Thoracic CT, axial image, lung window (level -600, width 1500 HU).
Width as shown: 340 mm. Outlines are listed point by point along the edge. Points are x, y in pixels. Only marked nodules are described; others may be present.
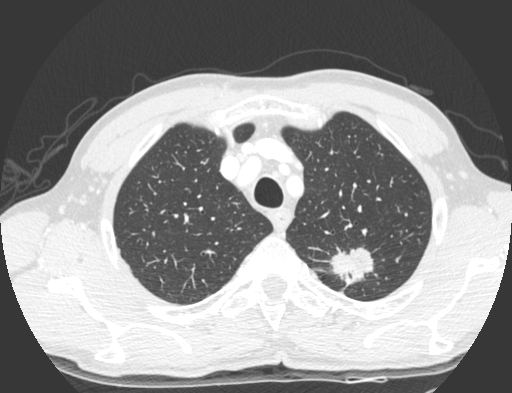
Findings: There is a solid nodule in the left upper lung, posteriorly, surrounded by aerated lung, measuring about 2.7 x 1.9 cm. Its outline runs through (370, 254) (363, 250) (354, 250) (347, 258) (339, 254) (331, 260) (331, 263) (338, 273) (351, 271) (355, 276) (358, 276) (370, 270).
Impression: Upper zone of the left lung: solid nodule, 2.7 cm.